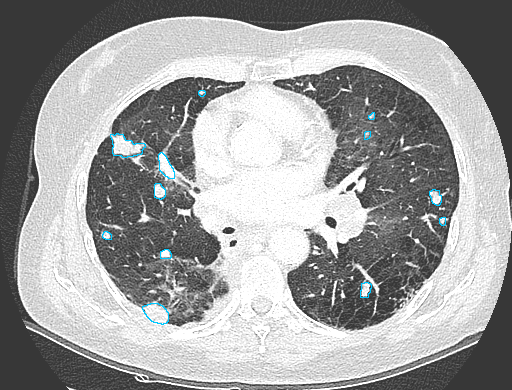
Thoracic CT, axial slice, lung window.
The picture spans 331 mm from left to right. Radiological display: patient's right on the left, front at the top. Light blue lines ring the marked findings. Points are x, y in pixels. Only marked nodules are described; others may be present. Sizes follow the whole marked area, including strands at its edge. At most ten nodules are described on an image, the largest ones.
Description: This slice shows at least 12 nodules. (1) Nodule, 0.5 x 0.4 cm, in the right lung, at (106, 235). (2) 2.3 x 1.4 cm cluster of touching nodules or irregular nodule in the right lung, anterior, at (121, 147). (3) 1.8 x 1.1 cm nodule in the right lung, posterior, at (155, 312). (4) 1.0 x 0.7 cm nodule in the right lung, away from the chest wall, at (159, 192). (5) 1.8 x 0.7 cm nodule in the right lung, at (164, 166). (6) Nodule, 0.6 x 0.6 cm, in the right lung, away from the chest wall, at (165, 254). (7) 1.0 x 0.7 cm nodule in the left mid zone, posteriorly, away from the chest wall, at (366, 287). (8) 0.5 x 0.3 cm nodule in the left mid zone, anterior, at (367, 134). (9) 1.0 x 0.6 cm nodule in the left mid lung, at (436, 199). (10) Nodule, 0.4 x 0.4 cm, in the left mid lung, at (442, 221).
Conclusion: Multiple pulmonary nodules in both lungs, up to 2.3 cm here.